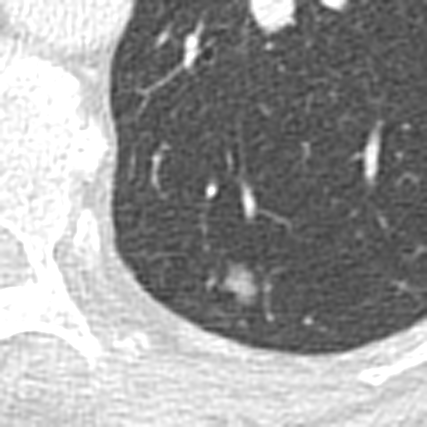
CT of the lungs, axial slice, magnified, lung window settings.
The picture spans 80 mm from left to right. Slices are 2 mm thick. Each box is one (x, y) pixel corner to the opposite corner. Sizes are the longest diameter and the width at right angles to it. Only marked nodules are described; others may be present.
Findings: There is a solid nodule in the lung, measuring about 9 x 6 mm. It is larger on the slices below. It lies within (224, 263) to (259, 309).